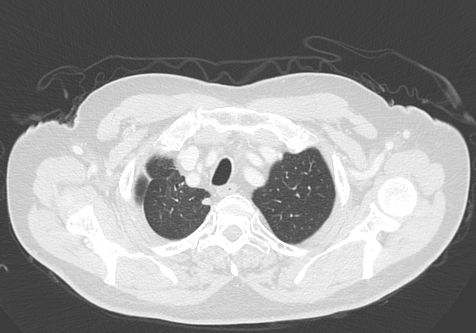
Thoracic CT, an overview slice, then enlarged views.
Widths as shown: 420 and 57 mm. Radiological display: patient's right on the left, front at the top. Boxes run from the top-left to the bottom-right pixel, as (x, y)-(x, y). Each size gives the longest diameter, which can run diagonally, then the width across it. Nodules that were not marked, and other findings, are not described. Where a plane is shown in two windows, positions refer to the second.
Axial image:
Solid nodule in the right apical zone, abutting the mediastinal or hilar structures, about 0.8 x 0.6 cm. Location on the image: (203, 199)-(211, 204).
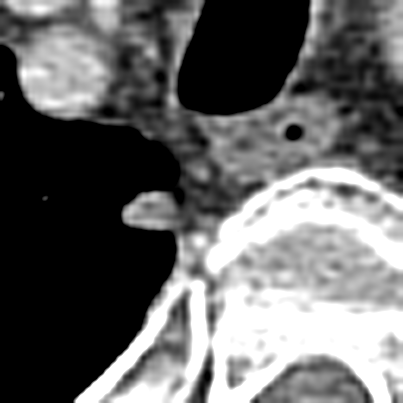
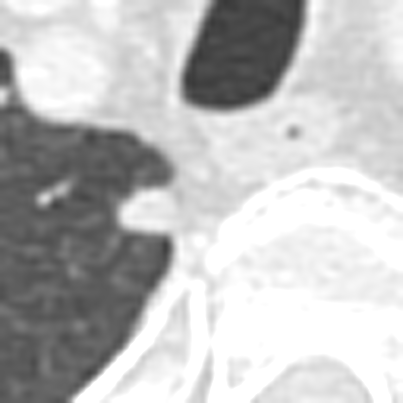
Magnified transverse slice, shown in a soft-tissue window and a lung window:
A solid nodule is seen in the lung, against the mediastinum or hilum; it measures about 0.8 x 0.6 cm on this slice. Location on the image: (126, 195)-(182, 232).
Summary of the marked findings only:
Solid nodule in the right apical zone, up to 0.8 cm on these images.